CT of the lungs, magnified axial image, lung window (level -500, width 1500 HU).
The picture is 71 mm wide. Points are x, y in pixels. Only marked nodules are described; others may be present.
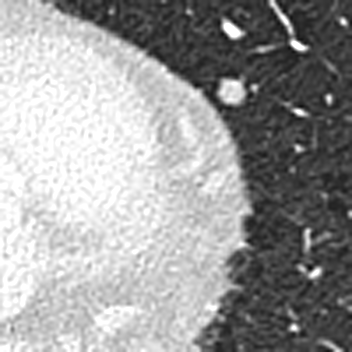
Findings: A solid nodule is seen in the lung; it measures about 6 mm on this slice. It lies at (233, 92).